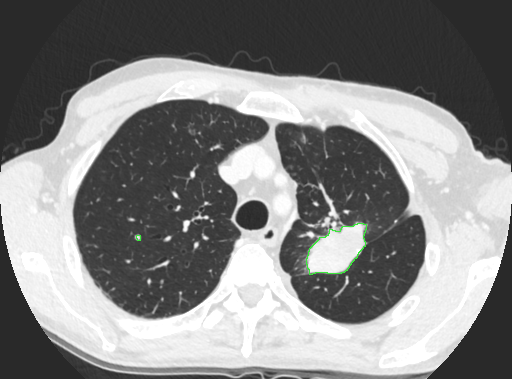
CT of the chest, transverse slice, lung window settings.
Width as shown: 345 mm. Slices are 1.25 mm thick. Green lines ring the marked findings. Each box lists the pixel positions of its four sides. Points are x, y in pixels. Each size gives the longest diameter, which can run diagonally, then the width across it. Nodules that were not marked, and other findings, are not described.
FINDINGS: Two lesions are seen on this slice. (1) 0.3 x 0.2 cm nodule in the right upper lung, at (138, 237). (2) Solid mass, 5.0 x 2.8 cm, in the left upper lung, within left=307, top=224, right=365, bottom=273.
Summary: Multiple pulmonary lesions in both lungs, up to 5.0 cm here.